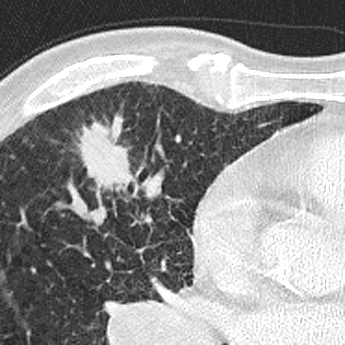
CT of the lungs, five magnified axial slices from top to bottom, lung window (level -500, width 1500 HU).
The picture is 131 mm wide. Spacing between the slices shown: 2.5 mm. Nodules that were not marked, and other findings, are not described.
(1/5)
A solid mass is seen in the lung, subpleural; it measures about 2.9 x 2.0 cm on this slice. It is dense throughout, with no ground-glass part.
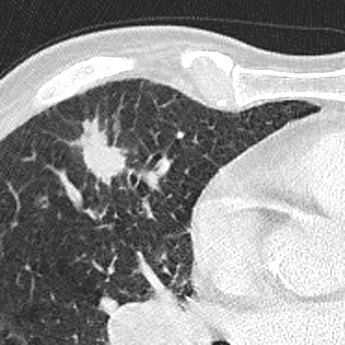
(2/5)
Solid mass in the lung, about 2.8 x 1.7 cm.
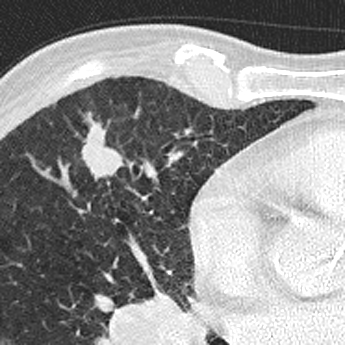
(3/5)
This slice shows a solid mass of about 2.7 x 1.4 cm in the lung. It is larger on the slices above.
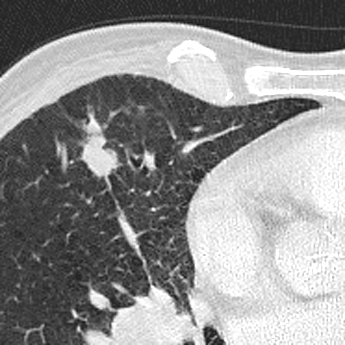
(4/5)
There is a solid mass in the lung, measuring about 2.4 x 1.3 cm. It is larger on the slices above.
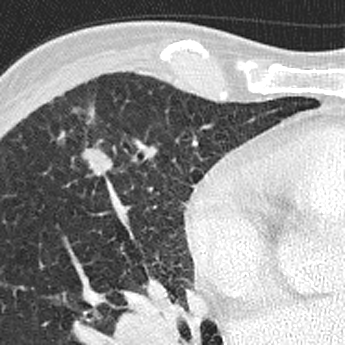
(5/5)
A solid mass is seen in the lung; it measures about 1.3 x 0.9 cm on this slice. It is larger on the slices above.
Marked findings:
Solid mass in the lung, up to 2.9 cm on these images.